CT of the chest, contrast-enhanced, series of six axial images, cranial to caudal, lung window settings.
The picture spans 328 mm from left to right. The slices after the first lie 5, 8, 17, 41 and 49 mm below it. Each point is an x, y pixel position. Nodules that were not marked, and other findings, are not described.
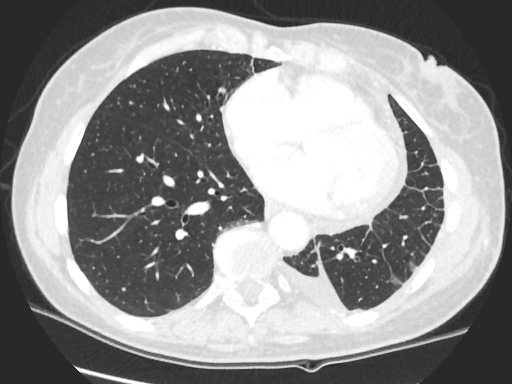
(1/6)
A nodule is seen in the lower zone of the right lung, posteriorly; it measures about 0.4 x 0.4 cm on this slice. It lies at (124, 289).
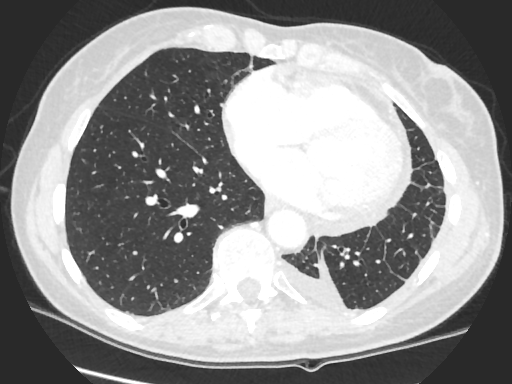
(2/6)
There are two pulmonary nodules on this slice. (1) Nodule, 0.3 x 0.3 cm, in the right lower zone, posterior, away from the chest wall, at (135, 254). (2) 0.4 x 0.4 cm nodule in the right lower lung, posteriorly, away from the chest wall, at (175, 280).
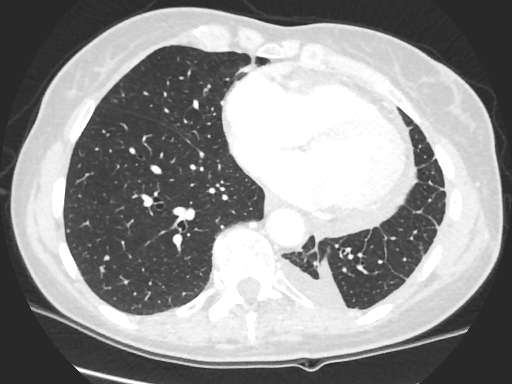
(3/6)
Nodule in the lower zone of the right lung, posteriorly, surrounded by aerated lung, about 0.4 x 0.4 cm. Position: (106, 258).
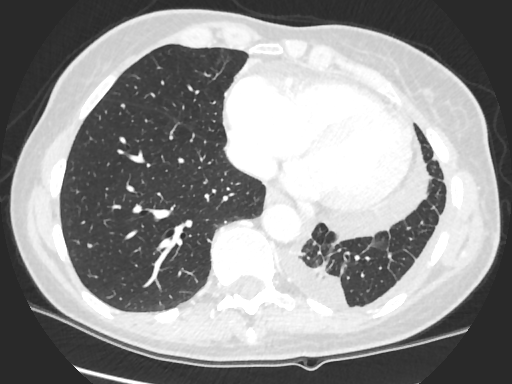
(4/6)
This slice shows two pulmonary nodules. (1) Nodule, 0.4 x 0.4 cm, in the right lower zone, posterior, at (89, 246). (2) Nodule, 0.3 x 0.3 cm, in the right lower zone, anteriorly, at (123, 106).
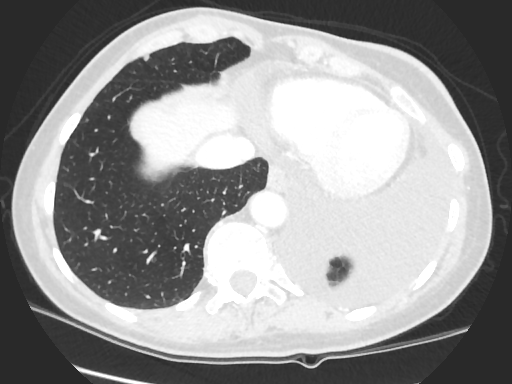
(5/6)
There is a nodule in the right basal lung, anterior, abutting the pleura, measuring about 0.5 x 0.4 cm. Location on the image: (146, 58).
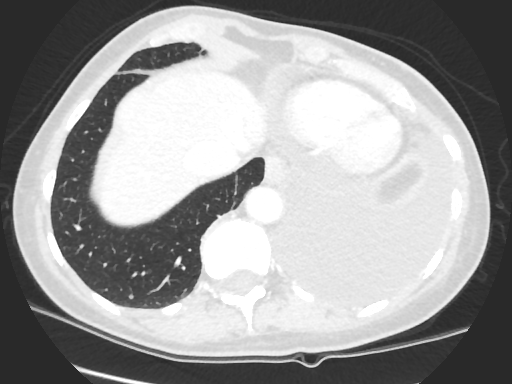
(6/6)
This slice shows a nodule of about 0.5 x 0.4 cm in the basal zone of the right lung, posterior, peripheral. It lies about 4 mm from the chest wall pleura. Position: (131, 297).
Summary: Multiple pulmonary nodules in the right lung.